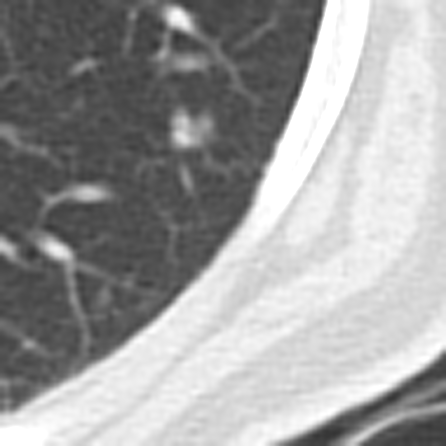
CT of the chest, magnified axial image, lung window.
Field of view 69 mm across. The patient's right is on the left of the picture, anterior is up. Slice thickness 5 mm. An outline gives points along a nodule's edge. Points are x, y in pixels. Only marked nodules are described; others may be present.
This slice shows a nodule of about 7 mm in the lung, subpleural. Its edge follows 186,108 174,124 174,142 181,149 199,149 210,142 215,121.